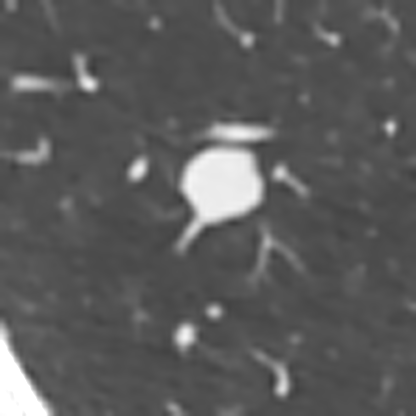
CT of the chest, targeted axial image, lung window (level -600, width 1600 HU).
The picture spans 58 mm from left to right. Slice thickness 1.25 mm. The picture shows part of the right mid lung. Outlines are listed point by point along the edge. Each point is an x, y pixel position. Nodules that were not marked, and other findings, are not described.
Findings: Solid pulmonary nodule in the right mid lung, away from the chest wall, about 10 x 10 mm. It is of uniform soft-tissue density and hides the vessels within it. Its outline runs through (244, 158) (217, 152) (198, 164) (191, 203) (210, 223) (246, 211) (263, 193).
Summary: 10 mm solid pulmonary nodule in the mid zone of the right lung.